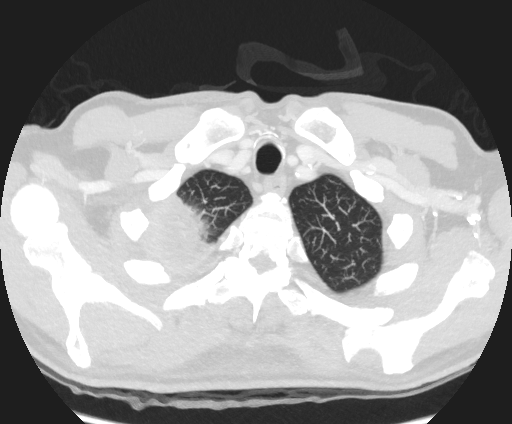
CT of the chest, 8 mm axial MIP, lung window.
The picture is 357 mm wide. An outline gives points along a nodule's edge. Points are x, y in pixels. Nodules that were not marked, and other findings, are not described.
Solid mass in the right upper lobe, posterior, about 64 x 51 mm. Outline: 168,191 148,212 142,250 152,268 178,282 188,275 203,273 216,257 212,254 214,247 203,243 198,236 202,229 201,215.